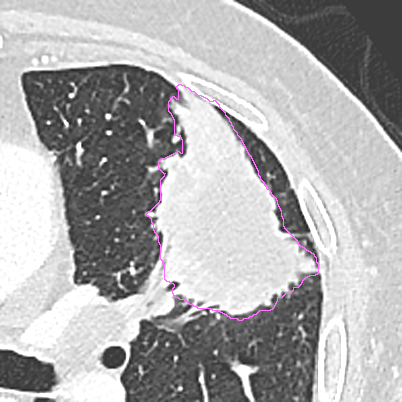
Thoracic CT, magnified axial slice, lung window.
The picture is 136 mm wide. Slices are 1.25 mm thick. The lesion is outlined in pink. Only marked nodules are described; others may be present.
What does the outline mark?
A solid mass is seen in the lung; it measures about 82 x 51 mm on this slice.